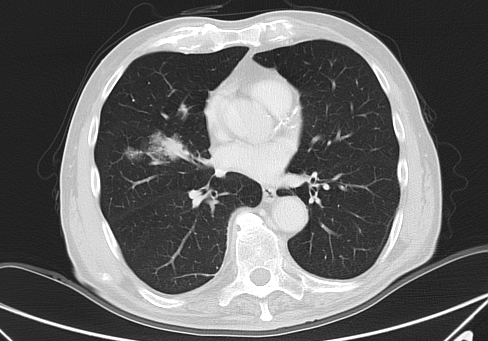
Thoracic CT, contrast-enhanced, transverse slice, lung window (level -450, width 1500 HU).
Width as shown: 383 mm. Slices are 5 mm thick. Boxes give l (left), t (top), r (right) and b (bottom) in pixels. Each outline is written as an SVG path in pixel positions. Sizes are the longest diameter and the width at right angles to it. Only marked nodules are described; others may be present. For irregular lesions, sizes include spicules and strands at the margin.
Description: This slice shows at least three lesions. (1) 14 by 11 mm nodule in the right lung, outline M126 150V154L131 160L143 153L140 150L131 146H129Z. (2) 35 by 22 mm irregular mass or group of merging nodules in the right lung, surrounded by aerated lung, outline M148 135L150 151L162 156L166 155L172 160L188 154L186 150L182 149L176 133L167 137L158 129L153 135Z. (3) 11 by 8 mm cluster of touching nodules or irregular nodule in the right lung, anterior, within l=178, t=103, r=187, b=116.
Conclusion: Multiple pulmonary lesions in the right lung, up to 35 mm here.